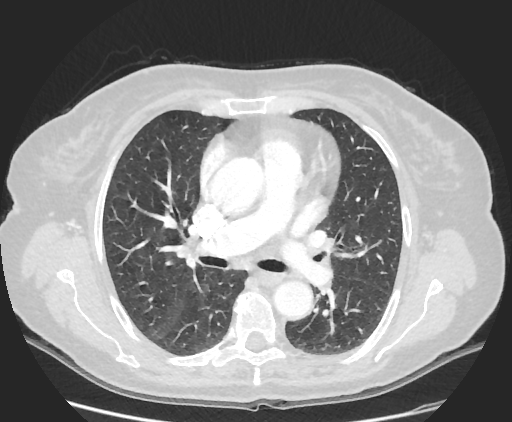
CT of the chest, axial image at the level of the middle lung zones, lung window settings.
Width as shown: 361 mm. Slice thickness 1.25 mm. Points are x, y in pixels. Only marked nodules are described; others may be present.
On this image: A nodule is seen in the right mid zone, against the mediastinum or hilum; it measures about 0.5 x 0.4 cm on this slice. It lies at (185, 222).
IMPRESSION: Nodule in the right mid lung, 0.5 cm.